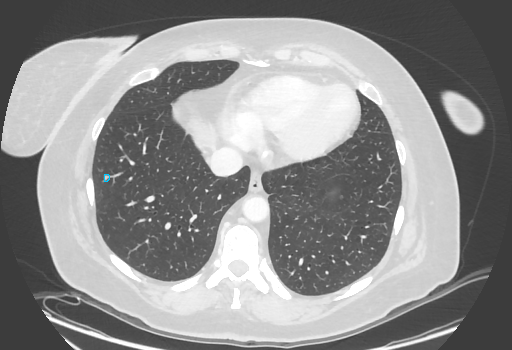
CT of the chest, contrast-enhanced, axial image, lung window.
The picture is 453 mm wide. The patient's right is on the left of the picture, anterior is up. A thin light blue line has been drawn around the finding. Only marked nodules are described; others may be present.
Findings: Nodule in the right lower lung, close to the pleura, about 0.5 x 0.4 cm. It lies about 10 mm from the chest wall pleura.
IMPRESSION: Right lower zone: nodule, 0.4 cm in average diameter.